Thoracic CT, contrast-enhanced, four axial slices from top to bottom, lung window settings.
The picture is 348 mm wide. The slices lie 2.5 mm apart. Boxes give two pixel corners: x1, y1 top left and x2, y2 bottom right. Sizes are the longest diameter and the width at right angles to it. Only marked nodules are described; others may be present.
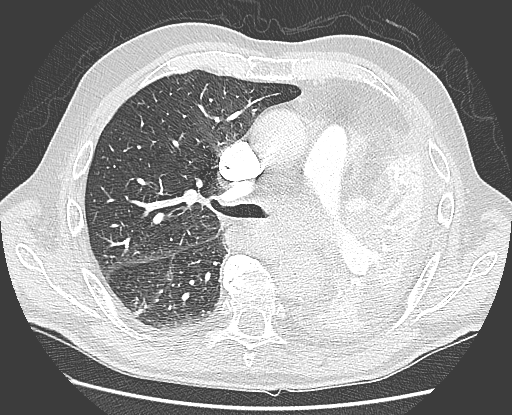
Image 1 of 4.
Solid pulmonary nodule in the right lung, posteriorly, about 0.9 x 0.4 cm. This slice passes near its upper edge. Position: x1=134 y1=310 x2=145 y2=317.
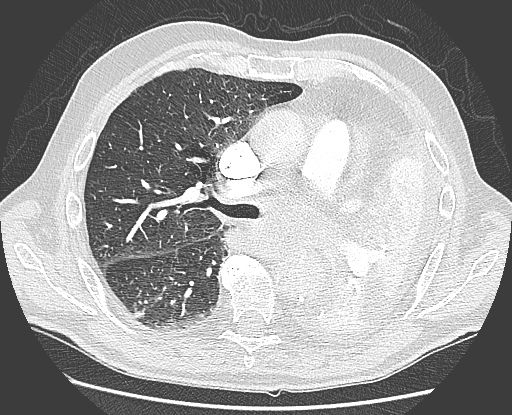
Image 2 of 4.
About 1.0 x 0.6 cm here. It is larger on the slices below. It lies within x1=134 y1=308 x2=145 y2=319.
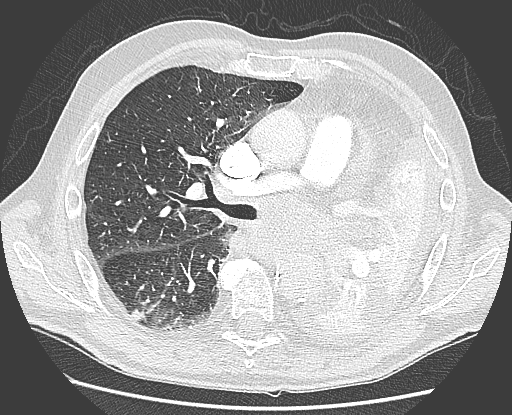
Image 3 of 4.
It measures about 0.9 x 0.7 cm on this slice. It is larger on the slices below. Location on the image: x1=131 y1=310 x2=143 y2=320.
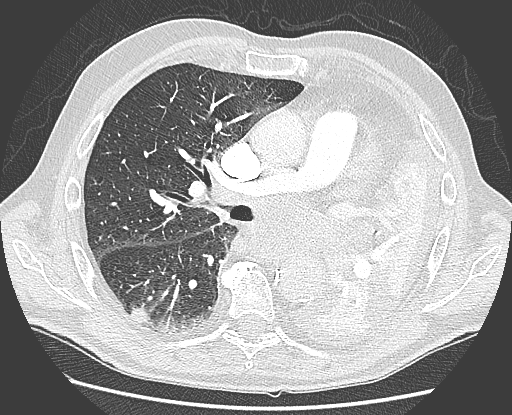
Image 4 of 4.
The pulmonary nodule measures about 1.2 x 1.0 cm here. Location on the image: x1=130 y1=308 x2=147 y2=322.
Conclusion: Solid pulmonary nodule in the right lung, up to 1.2 cm on these images.